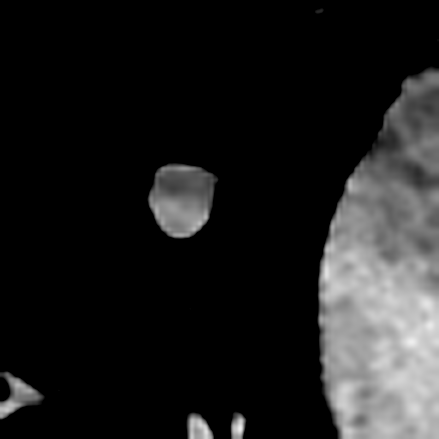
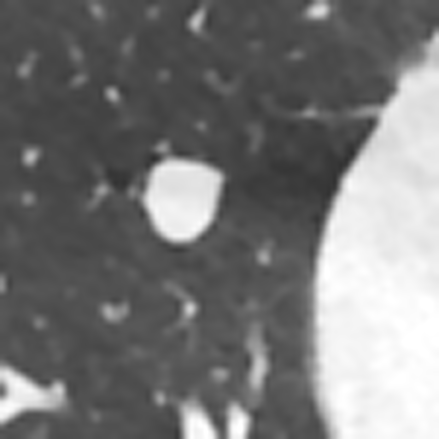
Chest CT, transverse slice, magnified, mediastinal window, then lung window.
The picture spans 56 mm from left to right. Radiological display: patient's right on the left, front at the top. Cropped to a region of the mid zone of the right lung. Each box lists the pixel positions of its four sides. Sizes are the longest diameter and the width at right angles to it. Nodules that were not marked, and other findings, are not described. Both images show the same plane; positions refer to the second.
Solid pulmonary nodule in the right mid lung, away from the chest wall, about 11 by 10 mm. It is dense throughout, with no ground-glass part. It lies within left=146, top=164, right=221, bottom=245.